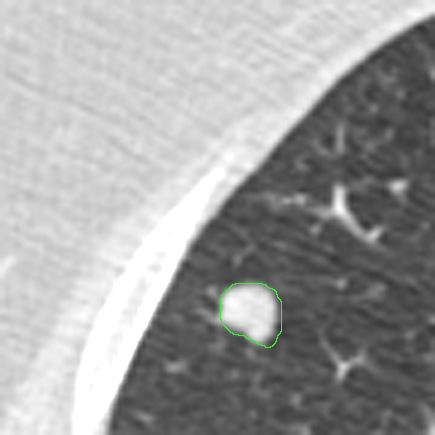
Thoracic CT, transverse slice, magnified, lung window (level -550, width 1400 HU).
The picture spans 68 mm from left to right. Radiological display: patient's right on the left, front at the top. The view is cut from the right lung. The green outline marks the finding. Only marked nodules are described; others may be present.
FINDINGS: Solid nodule in the right lung, close to the pleura, about 1.1 x 0.9 cm.
Impression: Solid nodule in the right lung, 1.1 cm.